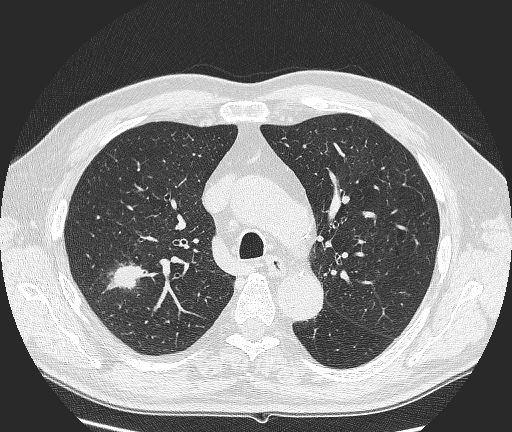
CT of the lungs, seven axial slices from top to bottom, lung window (level -550, width 1400 HU).
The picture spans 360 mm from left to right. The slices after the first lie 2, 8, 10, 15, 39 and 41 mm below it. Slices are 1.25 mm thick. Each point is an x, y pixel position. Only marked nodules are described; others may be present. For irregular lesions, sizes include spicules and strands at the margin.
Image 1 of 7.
This slice shows an irregularly shaped solid lung mass of about 31 x 21 mm in the upper zone of the right lung. It lies at (128, 277).
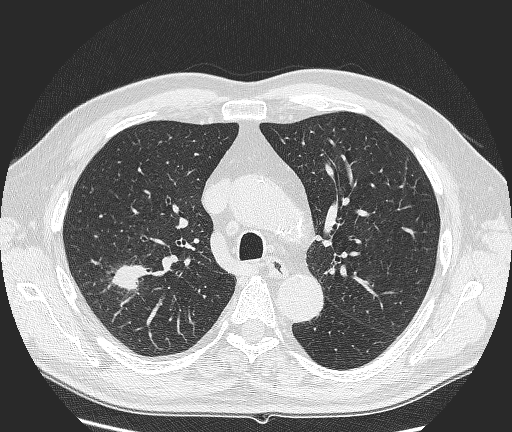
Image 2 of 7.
A solid lung mass is seen in the right upper zone; it measures about 26 x 19 mm on this slice. It is of uniform soft-tissue density and hides the vessels within it. Location on the image: (126, 278).
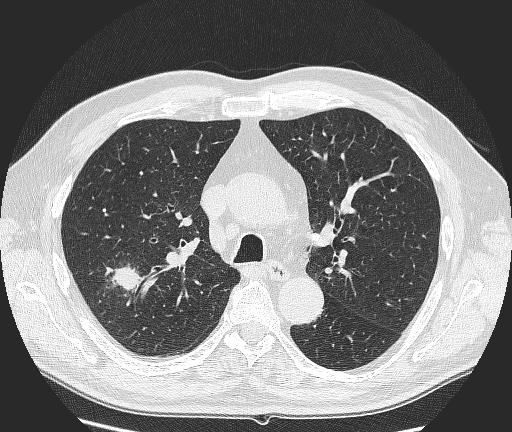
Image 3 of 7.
Solid lung mass in the right upper zone, about 28 x 17 mm. Position: (127, 277).
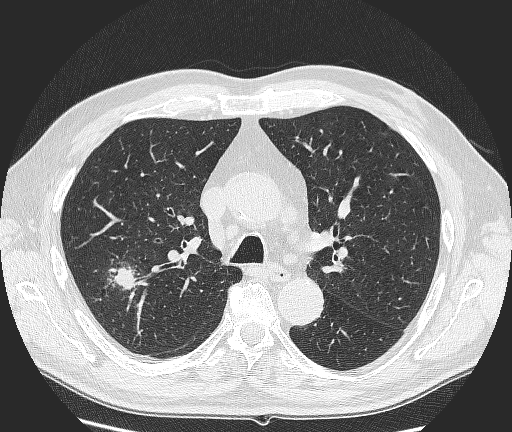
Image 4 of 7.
This slice shows a solid lung mass of about 17 x 14 mm in the right upper lung. It lies at (125, 277).
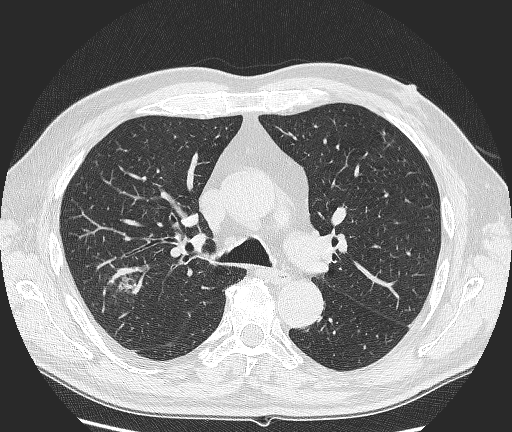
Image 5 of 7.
Solid lung mass in the right upper zone, about 12 x 11 mm. This slice passes near its lower edge. Position: (126, 283).
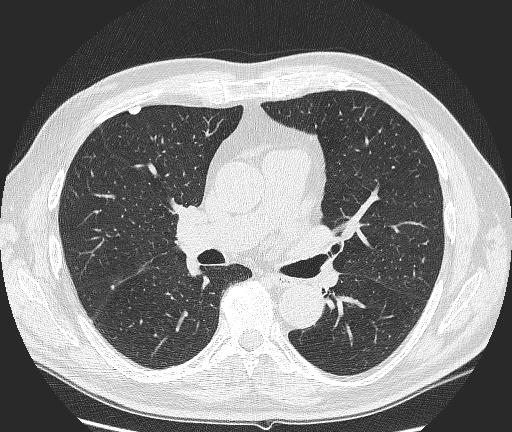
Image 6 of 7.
Ovoid densely calcified pulmonary nodule in the right mid zone, anterior, in contact with the chest wall pleura, about 9 x 5 mm. Location on the image: (135, 111).
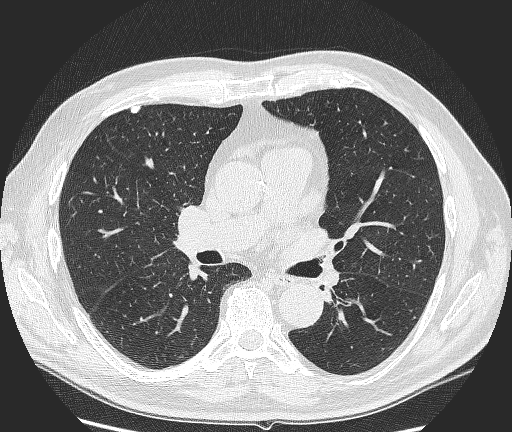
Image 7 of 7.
This slice shows an ovoid calcified pulmonary nodule of about 8 x 6 mm in the right mid lung, anteriorly, against the costal pleura. It lies at (134, 109).
Summary: Two lesions are seen on these slices in the right lung.